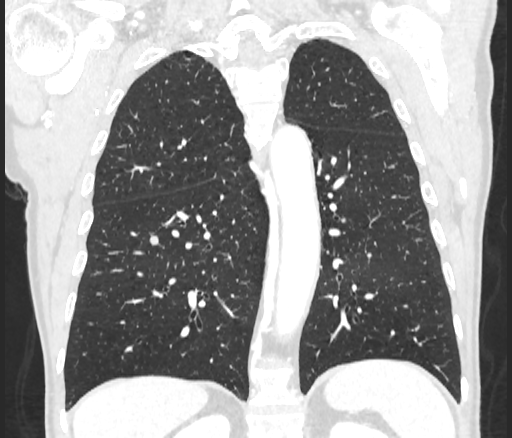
CT of the lungs with intravenous contrast, coronal reformat, lung window.
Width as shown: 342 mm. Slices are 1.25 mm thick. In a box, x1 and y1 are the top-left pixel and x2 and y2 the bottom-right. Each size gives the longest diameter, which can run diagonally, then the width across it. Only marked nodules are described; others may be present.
Findings: A solid nodule is seen in the right lung; it measures about 7 mm on this plane. It is of uniform soft-tissue density and hides the vessels within it. It lies within x1=150 y1=236 x2=158 y2=244.
Conclusion: Right lung: solid nodule, 7 mm.